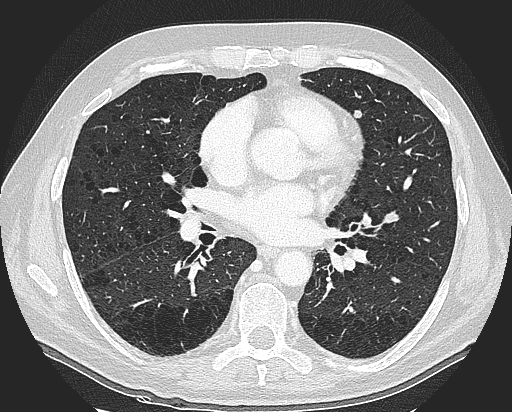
CT of the chest with intravenous contrast, whole-chest slice followed by magnified views.
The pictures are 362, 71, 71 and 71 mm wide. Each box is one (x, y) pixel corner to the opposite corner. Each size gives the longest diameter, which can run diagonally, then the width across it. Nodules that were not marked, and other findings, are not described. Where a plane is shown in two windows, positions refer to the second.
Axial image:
There is a rounded solid nodule in the left mid zone, anteriorly, measuring about 7 mm. Location on the image: (354, 110) to (362, 119).
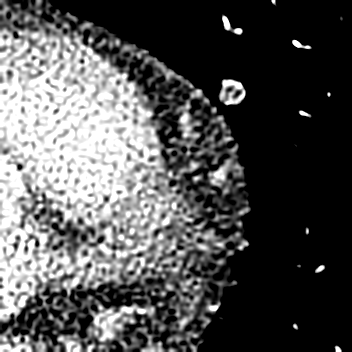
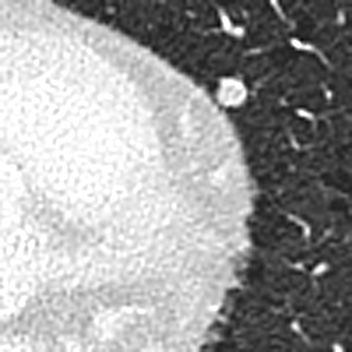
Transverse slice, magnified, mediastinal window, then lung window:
Rounded solid nodule in the lung, about 7 mm. It lies within (218, 77) to (249, 112).
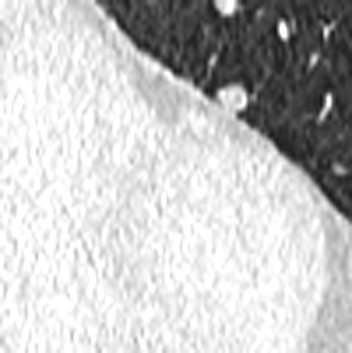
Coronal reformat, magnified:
This plane shows a solid nodule of about 6 mm in the lung. Position: (219, 85) to (248, 108).
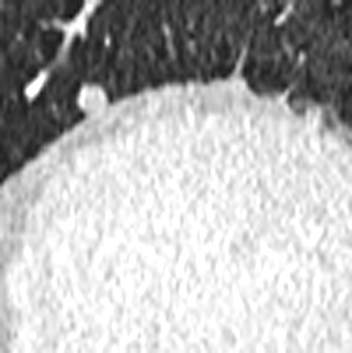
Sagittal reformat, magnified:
There is a solid nodule in the lung, measuring about 6 mm. Its bounding box is (80, 85) to (108, 108).
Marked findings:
Solid nodule in the mid zone of the left lung. It has a volume of about 120 mm³ and a craniocaudal extent of 5 mm.